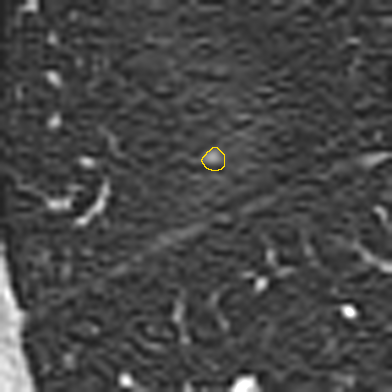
Chest CT, axial image, magnified, lung window settings.
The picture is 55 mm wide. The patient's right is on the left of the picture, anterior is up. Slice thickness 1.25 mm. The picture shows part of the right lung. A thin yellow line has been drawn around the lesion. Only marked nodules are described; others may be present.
FINDINGS: There is a pulmonary nodule in the right lung, away from the chest wall, measuring about 0.3 x 0.3 cm.